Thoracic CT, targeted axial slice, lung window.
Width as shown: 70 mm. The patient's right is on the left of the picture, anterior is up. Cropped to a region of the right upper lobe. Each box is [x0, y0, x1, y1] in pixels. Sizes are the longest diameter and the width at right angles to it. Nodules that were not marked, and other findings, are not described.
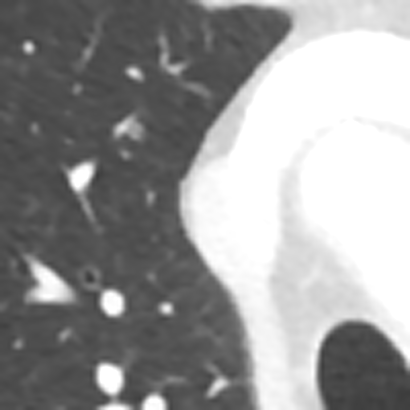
On this image: There is a nodule in the right upper lobe, measuring about 4 mm. Location on the image: [127, 123, 147, 142].